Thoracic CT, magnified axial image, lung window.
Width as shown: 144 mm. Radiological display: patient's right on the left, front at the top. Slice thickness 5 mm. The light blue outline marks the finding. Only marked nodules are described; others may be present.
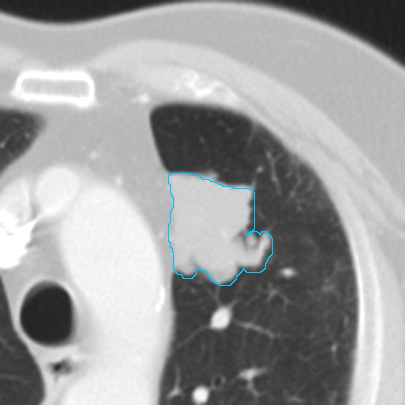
On this image: Solid mass in the lung, about 47 by 39 mm.